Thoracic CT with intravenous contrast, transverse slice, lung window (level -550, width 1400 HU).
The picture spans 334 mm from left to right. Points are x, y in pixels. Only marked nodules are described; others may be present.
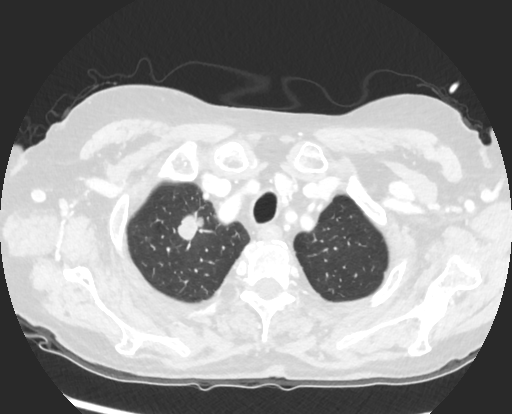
A solid pulmonary nodule is seen in the right lung; it measures about 1.7 x 1.3 cm on this slice. Location on the image: (189, 228).